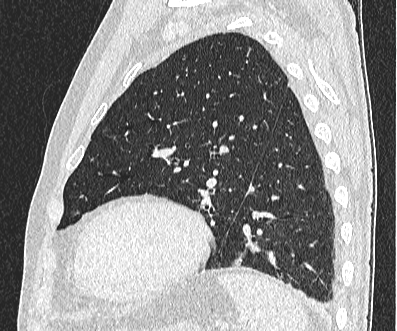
CT of the chest, sagittal reconstruction, lung window settings.
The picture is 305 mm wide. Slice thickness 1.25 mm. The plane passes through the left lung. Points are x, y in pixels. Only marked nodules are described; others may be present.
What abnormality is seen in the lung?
There is a solid nodule in the left mid lung, measuring about 5 mm.
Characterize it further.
It is of uniform soft-tissue density and hides the vessels within it.
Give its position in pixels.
It lies at (250, 188).